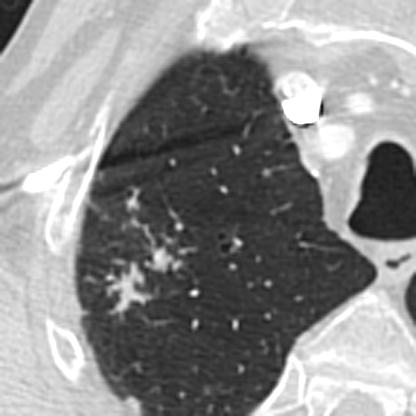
Thoracic CT, five magnified axial slices from top to bottom, lung window settings.
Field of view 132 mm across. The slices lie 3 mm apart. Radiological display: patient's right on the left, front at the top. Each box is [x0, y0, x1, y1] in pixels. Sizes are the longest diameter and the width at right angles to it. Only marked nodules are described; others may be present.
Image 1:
This slice shows at least three nodules. (1) Irregular nodule or cluster of touching nodules, 13 by 9 mm, within [114, 266, 144, 304]. (2) 5 mm nodule, within [128, 199, 138, 213]. (3) Solid nodule, 8 by 6 mm, within [151, 250, 171, 272].
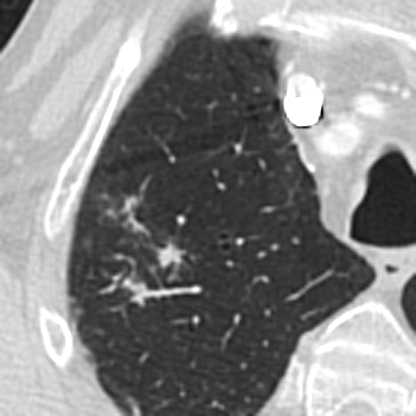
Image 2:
There is a solid nodule in the lung, measuring about 8 mm. Location on the image: [160, 245, 182, 267].
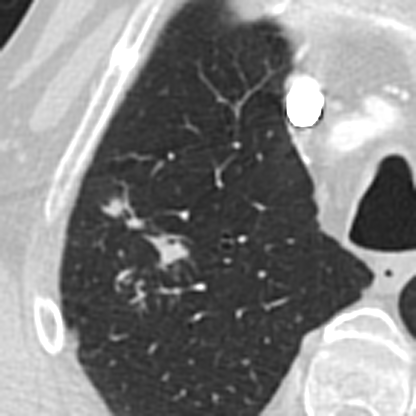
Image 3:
This slice shows at least three nodules. (1) 5 mm nodule, within [108, 202, 121, 216]. (2) Nodule, 4 mm, within [128, 219, 141, 229]. (3) 13 by 8 mm irregular nodule or cluster of touching nodules, within [152, 237, 188, 264].
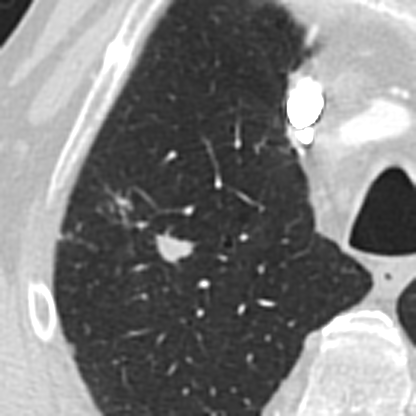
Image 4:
Solid nodule in the lung, about 12 by 8 mm. Its bounding box is [158, 236, 191, 261].
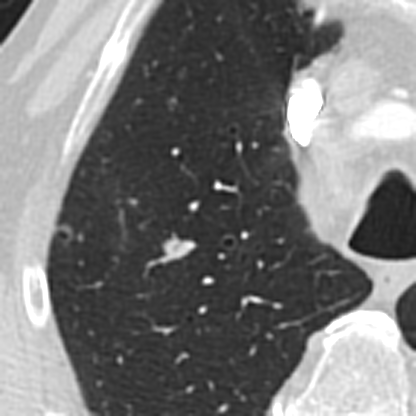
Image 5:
A solid nodule is seen in the lung; it measures about 6 by 4 mm on this slice. It lies within [166, 239, 179, 255].
IMPRESSION: Multiple pulmonary nodules.